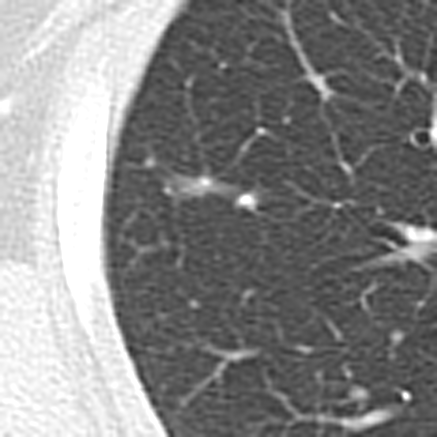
CT of the chest, enlarged transverse slice, lung window.
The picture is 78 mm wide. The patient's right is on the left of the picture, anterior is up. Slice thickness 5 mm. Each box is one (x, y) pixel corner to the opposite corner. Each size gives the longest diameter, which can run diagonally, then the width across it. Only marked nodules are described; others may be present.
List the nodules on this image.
This slice shows three pulmonary nodules. (1) 0.7 x 0.4 cm nodule, within (177, 177) to (214, 201). (2) 0.4 x 0.4 cm nodule, surrounded by aerated lung, within (348, 384) to (372, 406). (3) Nodule, 0.3 x 0.3 cm, surrounded by aerated lung, within (389, 333) to (404, 348).